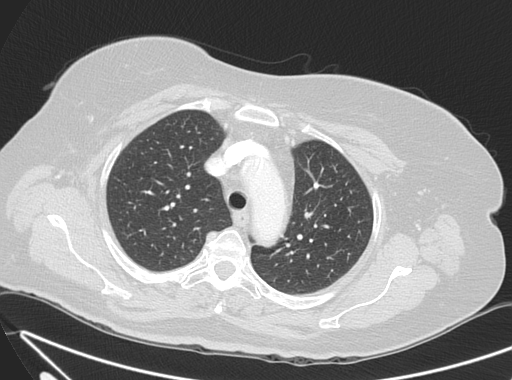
Thoracic CT with intravenous contrast, four axial slices from top to bottom, lung window (level -500, width 1500 HU).
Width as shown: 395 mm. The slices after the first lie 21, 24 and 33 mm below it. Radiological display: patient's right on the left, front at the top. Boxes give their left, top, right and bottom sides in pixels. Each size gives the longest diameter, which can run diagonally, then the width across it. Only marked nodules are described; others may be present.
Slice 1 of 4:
No nodule is marked on this slice.
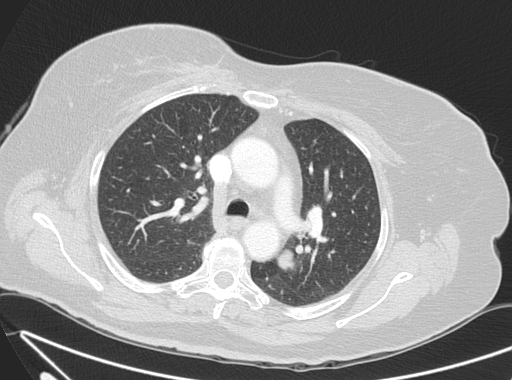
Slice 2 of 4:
A solid pulmonary nodule is seen in the left lung, posteriorly; it measures about 17 by 14 mm on this slice. Location on the image: left=278, top=250, right=294, bottom=270.
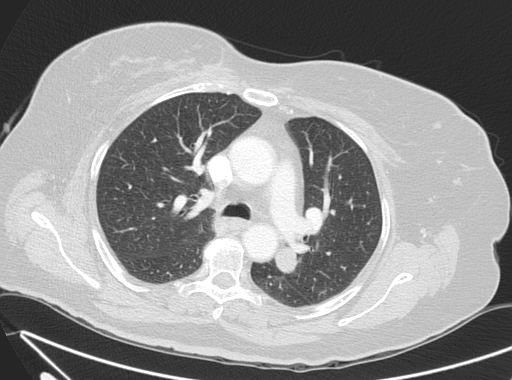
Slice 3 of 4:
The pulmonary nodule measures about 21 by 17 mm here. Location on the image: left=275, top=247, right=297, bottom=273.
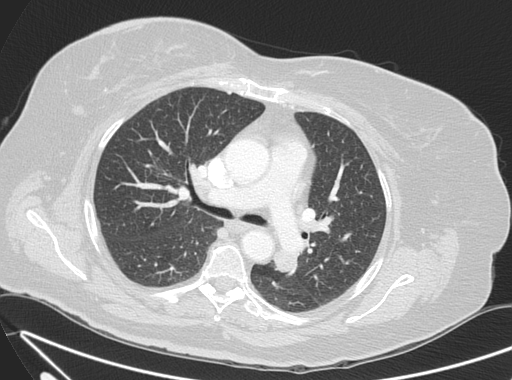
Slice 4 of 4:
About 21 by 18 mm here. It is dense throughout, with no ground-glass part. Its bounding box is left=274, top=250, right=297, bottom=272.
Impression: Solid pulmonary nodule in the left lung, up to 21 mm on these images.